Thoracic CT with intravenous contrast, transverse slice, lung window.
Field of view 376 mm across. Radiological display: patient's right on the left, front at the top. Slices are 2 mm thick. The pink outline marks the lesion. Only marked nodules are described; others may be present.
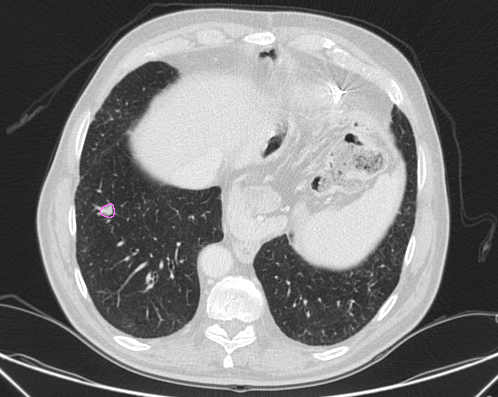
On this image: There is a solid lung nodule in the right lower zone, measuring about 10 x 9 mm.